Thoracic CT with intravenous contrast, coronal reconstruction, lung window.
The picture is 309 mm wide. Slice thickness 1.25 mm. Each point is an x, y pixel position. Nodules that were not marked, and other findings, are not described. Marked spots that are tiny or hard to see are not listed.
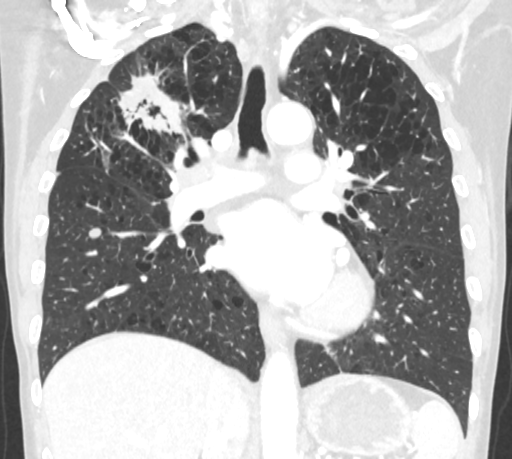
On this image: Solid nodule in the right lung, about 7 mm. It is of uniform soft-tissue density and hides the vessels within it. Location on the image: (94, 234).
Summary: Right lung: solid nodule, 7 mm.